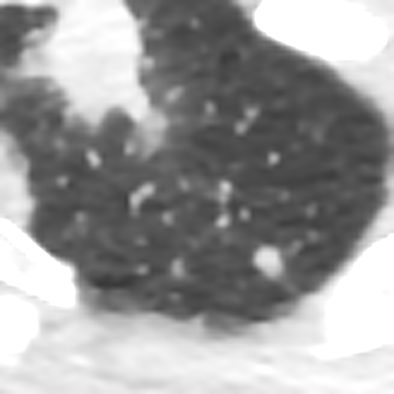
CT of the lungs, axial image, magnified, lung window (level -550, width 1400 HU).
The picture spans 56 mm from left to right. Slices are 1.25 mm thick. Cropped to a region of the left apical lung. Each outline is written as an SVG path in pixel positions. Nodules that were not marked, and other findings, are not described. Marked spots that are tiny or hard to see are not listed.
Lung nodule in the apical zone of the left lung, about 5 mm. Its outline runs through M260 251L255 271L266 282H280L282 261L270 250Z.